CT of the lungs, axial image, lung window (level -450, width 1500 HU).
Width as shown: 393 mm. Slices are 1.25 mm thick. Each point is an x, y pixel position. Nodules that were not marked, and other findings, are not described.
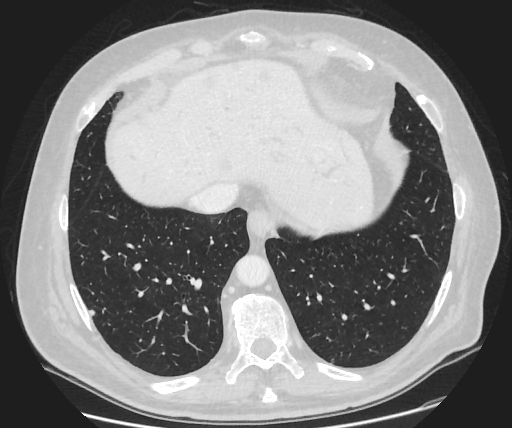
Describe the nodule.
This slice shows a nodule of about 6 x 4 mm in the lower zone of the right lung, posterior, against the costal pleura.
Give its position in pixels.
It lies at (93, 312).